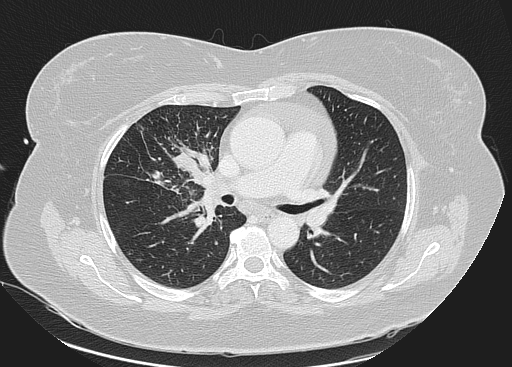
CT of the lungs with intravenous contrast, six axial slices from top to bottom, lung window.
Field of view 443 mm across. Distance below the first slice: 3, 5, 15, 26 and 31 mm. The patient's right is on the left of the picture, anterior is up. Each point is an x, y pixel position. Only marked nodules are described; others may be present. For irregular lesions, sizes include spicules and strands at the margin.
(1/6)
Two lesions are seen on this slice. (1) 32 x 20 mm solid mass in the right lung, at (185, 162). (2) Nodule, 4 mm, in the right mid zone, posterior, away from the chest wall, at (216, 243).
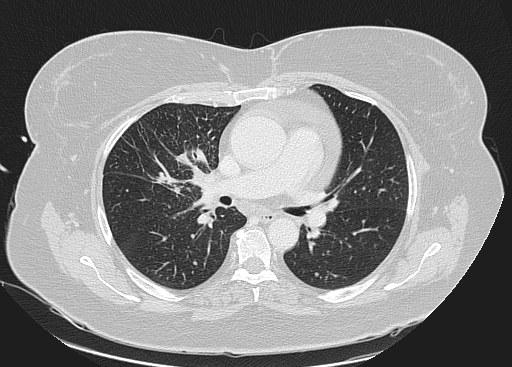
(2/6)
At least six lesions are seen on this slice. (1) 33 x 17 mm irregular mass or group of merging nodules in the right lung, at (197, 176). (2) Nodule, 4 mm, in the right mid zone, surrounded by aerated lung, at (193, 236). (3) Nodule, 5 mm, in the right mid lung, posterior, away from the chest wall, at (195, 263). (4) Nodule, 6 x 4 mm, in the left mid lung, posterior, subpleural, at (317, 275). (5) 5 mm nodule in the left mid zone, surrounded by aerated lung, at (363, 221). (6) 4 mm nodule in the left mid zone, at (365, 187).
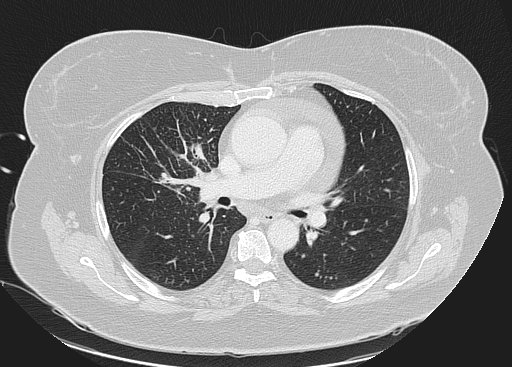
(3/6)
Three nodules are seen on this slice. (1) 6 x 4 mm nodule in the left mid lung, posterior, surrounded by aerated lung, at (303, 256). (2) 5 mm nodule in the left mid zone, posteriorly, close to the pleura, at (317, 274). (3) 5 mm nodule in the left mid lung, posterior, subpleural, at (331, 278).
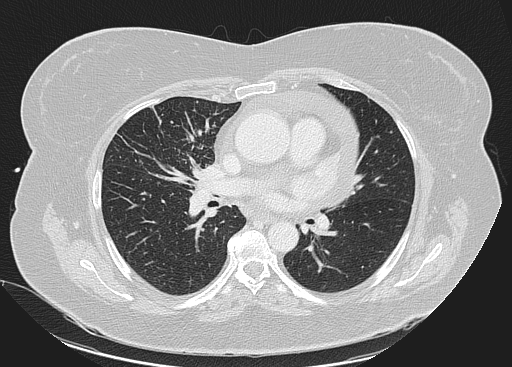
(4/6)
Nodule in the left mid lung, anteriorly, peripheral, about 4 mm. Position: (391, 132).
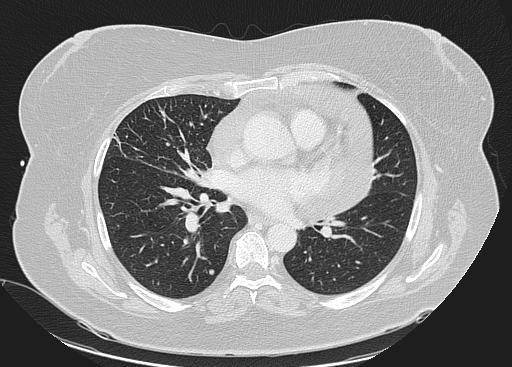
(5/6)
Two nodules are seen on this slice. (1) 5 mm nodule in the right lung, anterior, surrounded by aerated lung, at (168, 144). (2) 6 mm nodule in the right lung, posteriorly, at (212, 272).
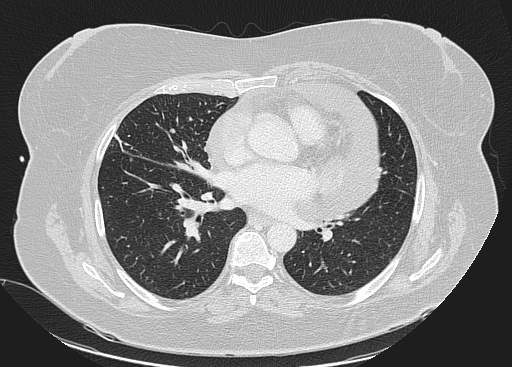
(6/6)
Nodule in the right lung, anteriorly, surrounded by aerated lung, about 5 mm. Position: (172, 131).
IMPRESSION: Multiple pulmonary lesions in both lungs.